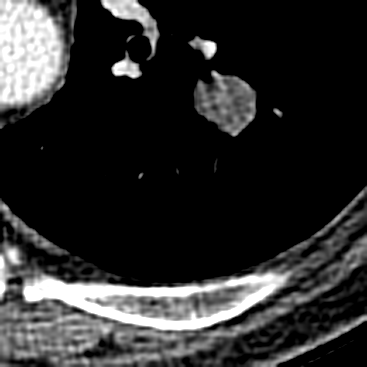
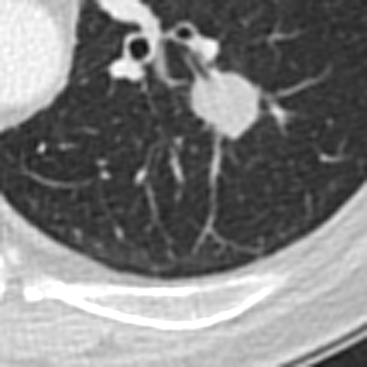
CT of the lungs, multiplanar views of a nodule.
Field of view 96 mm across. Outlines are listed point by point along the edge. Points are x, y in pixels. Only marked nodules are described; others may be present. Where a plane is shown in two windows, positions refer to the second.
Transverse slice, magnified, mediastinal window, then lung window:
This slice shows a solid nodule of about 2.1 x 1.8 cm in the lung, away from the chest wall. Outline: 207,69 199,73 189,87 189,108 210,129 234,143 242,139 263,114 263,91 245,76.
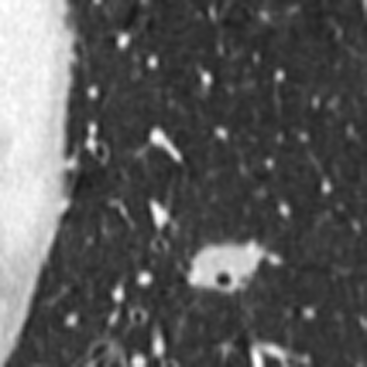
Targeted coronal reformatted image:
This plane shows a solid nodule of about 1.8 x 1.3 cm in the lung. Its outline runs through 260,259 246,246 225,241 219,245 204,245 191,264 202,288 239,290 256,273.
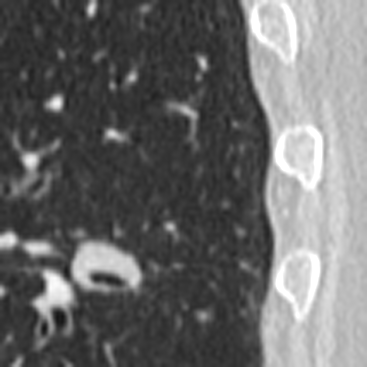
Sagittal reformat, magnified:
Solid nodule in the lung, about 1.9 x 1.4 cm. Its edge follows 73,257 71,271 84,289 109,286 132,290 142,281 141,268 134,255 107,241 83,241.
Summary: Solid nodule in the lung. It has a volume of about 2.3 mL and a craniocaudal extent of 13 mm.